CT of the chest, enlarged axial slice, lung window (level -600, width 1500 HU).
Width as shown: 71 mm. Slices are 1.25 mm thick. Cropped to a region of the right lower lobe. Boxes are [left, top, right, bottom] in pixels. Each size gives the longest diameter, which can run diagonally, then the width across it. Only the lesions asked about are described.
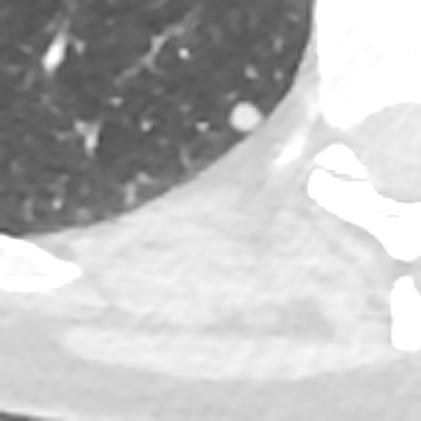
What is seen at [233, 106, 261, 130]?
Pulmonary nodule in the right lower lobe, about 5 mm.